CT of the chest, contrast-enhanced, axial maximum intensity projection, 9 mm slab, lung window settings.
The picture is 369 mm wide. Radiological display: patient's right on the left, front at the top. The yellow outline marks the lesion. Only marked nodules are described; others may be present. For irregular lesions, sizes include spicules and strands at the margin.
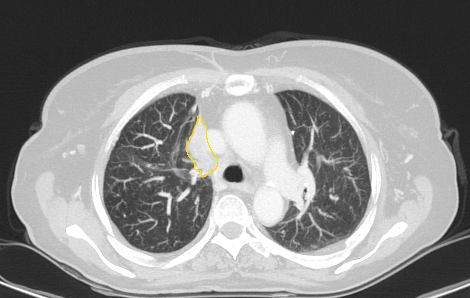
A lobulated or irregular solid mass is seen in the right lung; it measures about 46 x 22 mm on this projection.